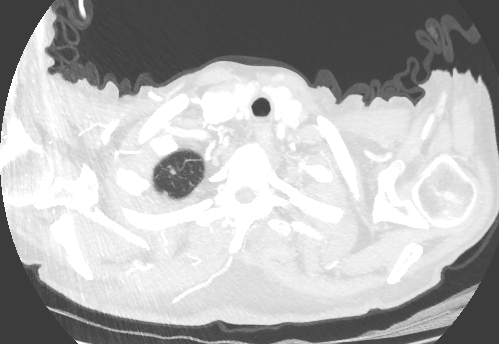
Thoracic CT, axial MIP over 9 mm, lung window settings.
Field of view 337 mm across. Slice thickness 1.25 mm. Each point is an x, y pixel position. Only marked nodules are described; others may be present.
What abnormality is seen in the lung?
Nodule in the right lung, about 5 mm.
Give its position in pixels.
Position: (173, 172).